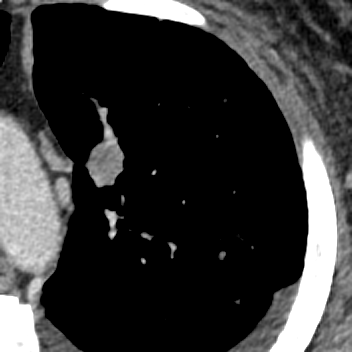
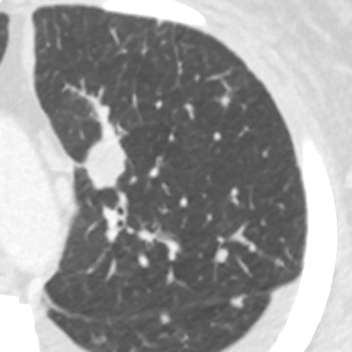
CT of the chest, enlarged transverse slice, shown in a soft-tissue window and a lung window.
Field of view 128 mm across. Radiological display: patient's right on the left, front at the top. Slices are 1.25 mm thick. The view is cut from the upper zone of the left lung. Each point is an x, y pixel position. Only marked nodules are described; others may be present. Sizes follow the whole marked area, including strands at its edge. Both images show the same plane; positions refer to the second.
{"findings": "This slice shows at least five lesions. (1) 32 x 17 mm irregular mass or group of merging nodules in the upper zone of the left lung, at (107, 158). (2) Pulmonary nodule, 4 mm, in the left lung, at (165, 320). (3) 7 x 5 mm pulmonary nodule in the left lung, surrounded by aerated lung, at (223, 255). (4) 4 mm pulmonary nodule in the left lung, at (226, 102). (5) Pulmonary nodule, 6 mm, in the left lung, at (239, 302).", "impression": "Multiple pulmonary lesions, up to 32 mm here."}